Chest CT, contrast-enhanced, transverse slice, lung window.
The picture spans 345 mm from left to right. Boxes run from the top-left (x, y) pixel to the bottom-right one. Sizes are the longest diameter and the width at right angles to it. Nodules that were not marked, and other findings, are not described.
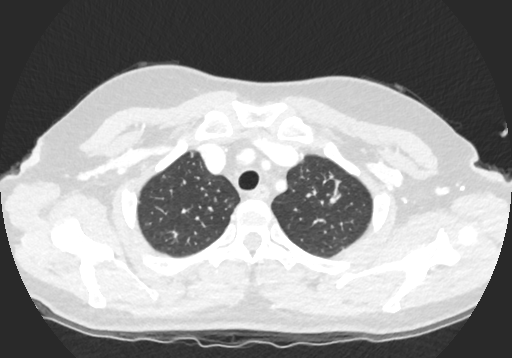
On this image: This slice shows a nodule of about 6 mm in the upper zone of the left lung. Location on the image: (329, 197) to (336, 204).